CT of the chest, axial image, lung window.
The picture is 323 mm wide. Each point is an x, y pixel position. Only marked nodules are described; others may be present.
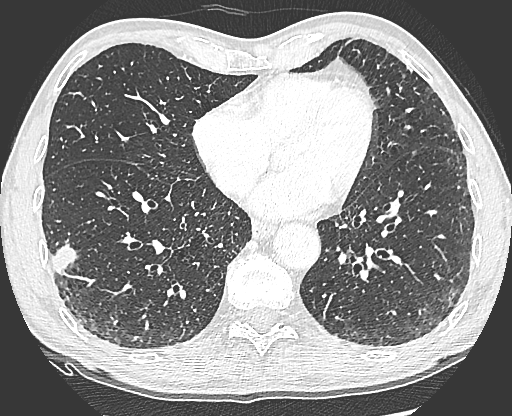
Findings: There is a solid pulmonary nodule in the lower zone of the right lung, against the costal pleura, measuring about 20 x 16 mm. It is of uniform soft-tissue density and hides the vessels within it. Position: (66, 255).
Conclusion: 20 mm solid pulmonary nodule in the lower zone of the right lung.